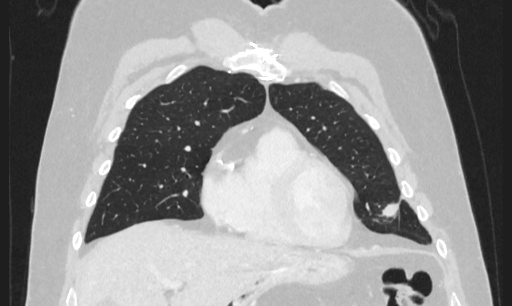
Chest CT, contrast-enhanced, coronal reformatted image, lung window.
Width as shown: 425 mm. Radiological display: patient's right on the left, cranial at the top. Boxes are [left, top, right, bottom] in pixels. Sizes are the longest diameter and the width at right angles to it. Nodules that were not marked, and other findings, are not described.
There is a solid nodule in the left lower zone, measuring about 16 x 12 mm. It is dense throughout, with no ground-glass part. Its bounding box is [383, 202, 399, 216].